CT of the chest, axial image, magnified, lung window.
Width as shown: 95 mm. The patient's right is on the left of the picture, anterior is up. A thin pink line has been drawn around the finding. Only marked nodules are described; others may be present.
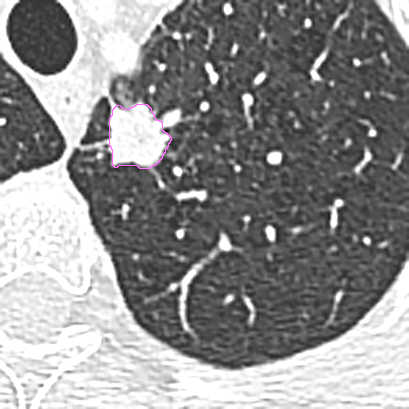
Findings: A solid nodule is seen in the lung; it measures about 16 by 14 mm on this slice. It is of uniform soft-tissue density and hides the vessels within it.
Impression: 16 mm solid nodule in the lung.